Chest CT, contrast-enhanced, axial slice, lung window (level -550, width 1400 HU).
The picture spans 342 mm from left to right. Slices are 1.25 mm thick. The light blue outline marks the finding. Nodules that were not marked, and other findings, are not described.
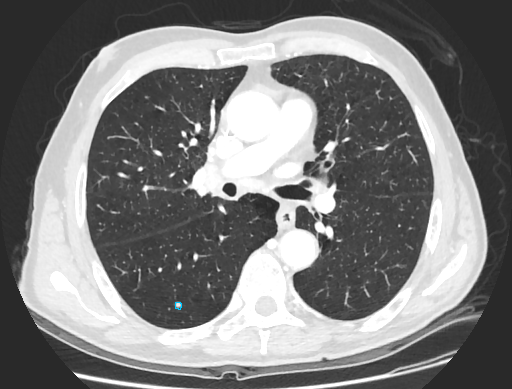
A nodule is seen in the mid zone of the right lung, posteriorly; it measures about 4 mm on this slice.